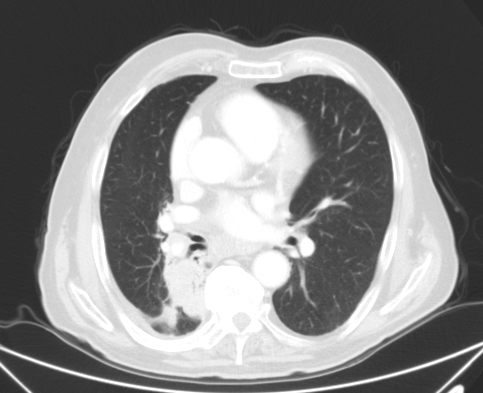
Thoracic CT, contrast-enhanced, series of six axial images, cranial to caudal, lung window (level -550, width 1400 HU).
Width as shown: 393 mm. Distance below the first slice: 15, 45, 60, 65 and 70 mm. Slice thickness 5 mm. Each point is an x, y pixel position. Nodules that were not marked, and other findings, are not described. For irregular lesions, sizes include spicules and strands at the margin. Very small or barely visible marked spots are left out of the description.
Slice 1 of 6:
This slice shows a group of merging nodules or irregular mass of about 65 by 42 mm in the right lower lobe, posteriorly. Location on the image: (186, 282).
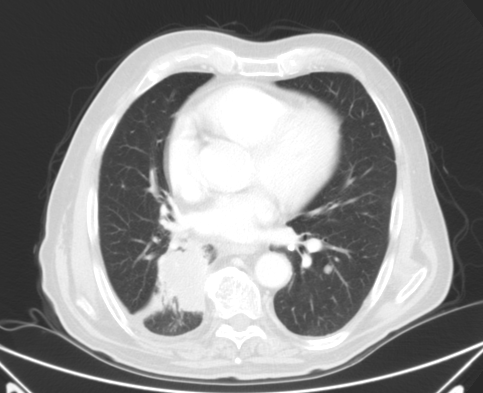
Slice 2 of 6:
There are two pulmonary lesions on this slice. (1) 69 by 57 mm solid lung mass in the right lower lobe, posterior, at (180, 283). (2) Lung nodule, 8 mm, in the left lung, posterior, away from the chest wall, at (328, 269).
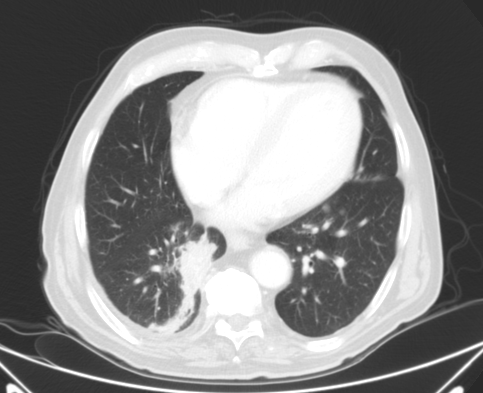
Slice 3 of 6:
At least three lesions are seen on this slice. (1) Group of merging nodules or irregular mass, 93 by 33 mm, in the right lower lobe, posterior, at (195, 257). (2) Lung nodule, 7 mm, in the lower zone of the left lung, at (326, 209). (3) Lung nodule, 5 mm, in the left lower lung, at (342, 212).
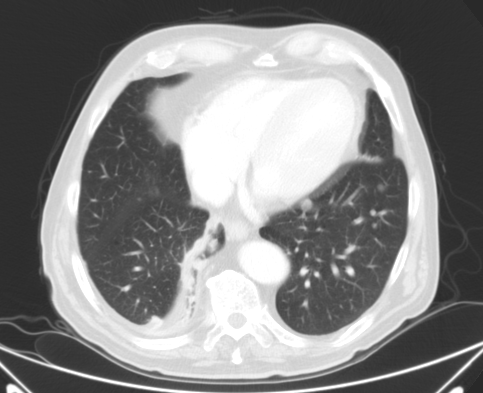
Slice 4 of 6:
At least two nodules are seen on this slice. (1) 12 by 10 mm lung nodule in the left lower lung, at (307, 205). (2) 7 mm lung nodule in the left lower lung, at (381, 188).
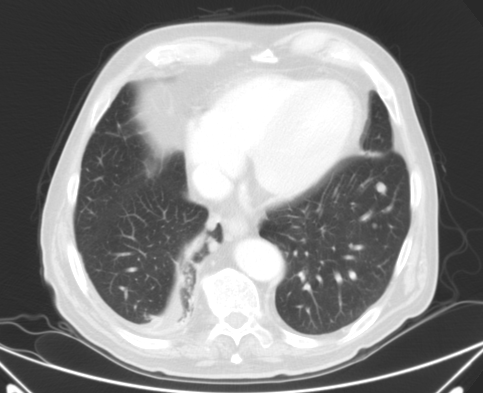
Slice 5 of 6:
This slice shows an ovoid lung nodule of about 12 by 9 mm in the lower zone of the left lung, away from the chest wall. Position: (380, 187).
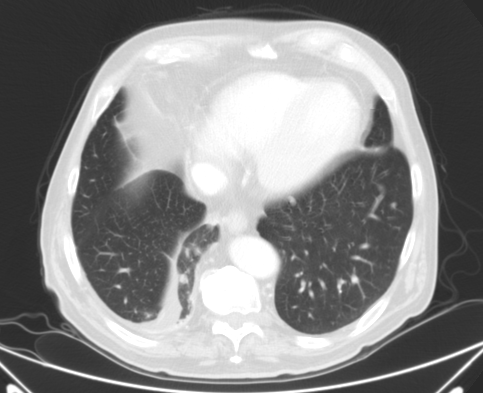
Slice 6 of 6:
At least three nodules are seen on this slice. (1) Lung nodule, 8 mm, in the right lower lung, at (198, 251). (2) Lung nodule, 8 mm, in the left lower zone, at (293, 202). (3) Lung nodule, 6 by 4 mm, in the lower zone of the left lung, at (392, 204).
Summary: These slices show multiple lesions in both lungs.